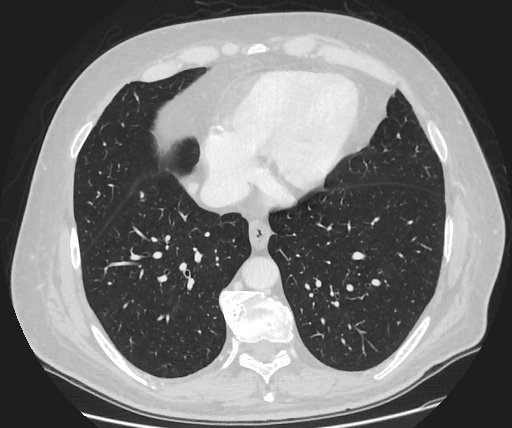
CT of the lungs with intravenous contrast, series of seven axial images, cranial to caudal, lung window settings.
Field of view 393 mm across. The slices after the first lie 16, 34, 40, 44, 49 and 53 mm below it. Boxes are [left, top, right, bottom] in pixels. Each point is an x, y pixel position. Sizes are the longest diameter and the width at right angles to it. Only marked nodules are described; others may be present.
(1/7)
A solid nodule is seen in the right lower zone; it measures about 6 x 4 mm on this slice. This slice passes near its lower edge. Location on the image: (142, 195).
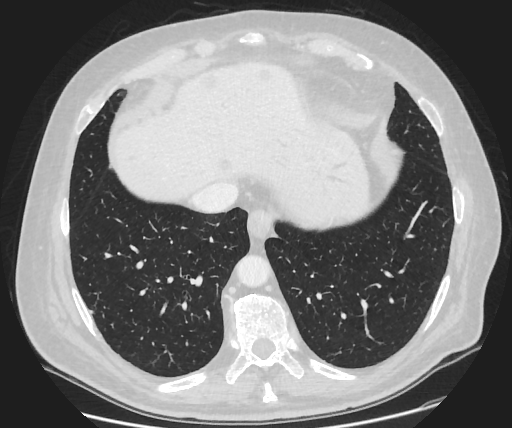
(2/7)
Nodule in the lower zone of the right lung, posteriorly, about 4 mm. This slice passes near its upper edge. Location on the image: (93, 312).
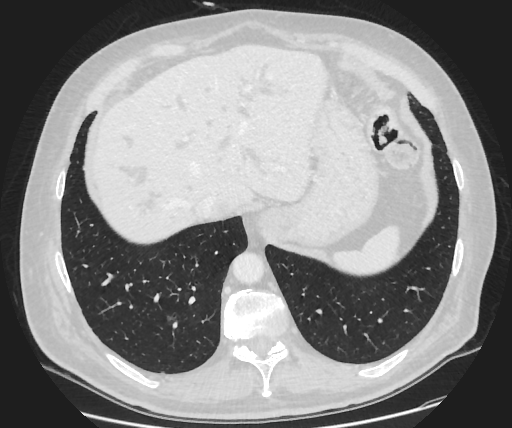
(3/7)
This slice shows a solid nodule of about 4 mm in the right lower lobe, posteriorly. It lies at (169, 318).
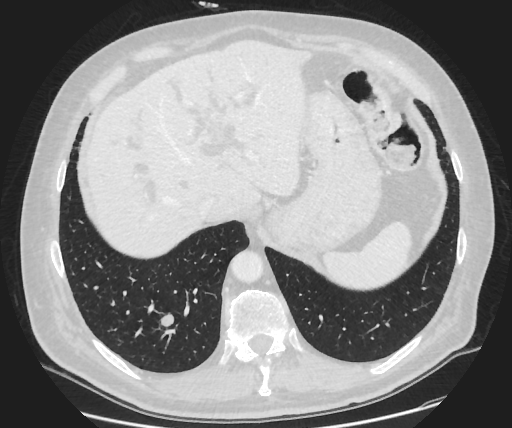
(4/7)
A round solid nodule is seen in the right lower lobe, posterior, away from the chest wall; it measures about 12 x 10 mm on this slice. It is of uniform soft-tissue density and hides the vessels within it. Its bounding box is [161, 313, 174, 327].
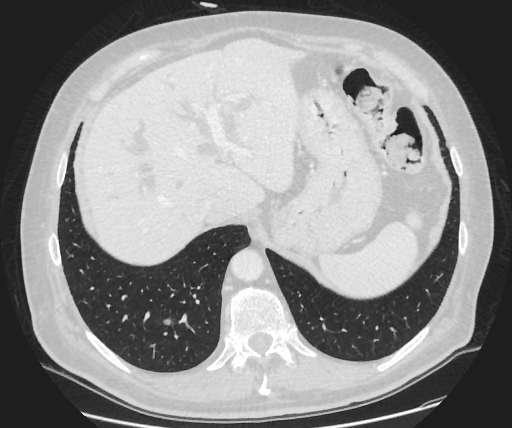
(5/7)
This slice shows a solid nodule of about 8 x 6 mm in the right lower lobe, posteriorly. Its bounding box is [163, 317, 172, 325].
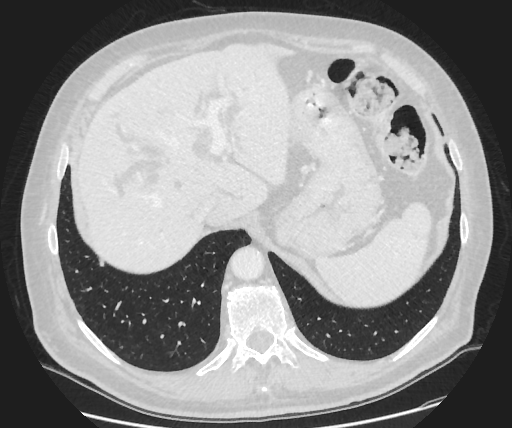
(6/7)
A nodule is seen in the right lower lung; it measures about 6 x 4 mm on this slice. Location on the image: (102, 263).
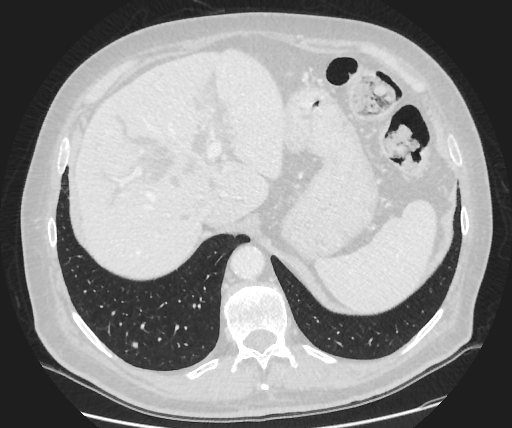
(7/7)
Nodule in the right lower lung, posteriorly, about 6 mm. It lies at (135, 345).
Impression: These slices show multiple nodules in the right lung.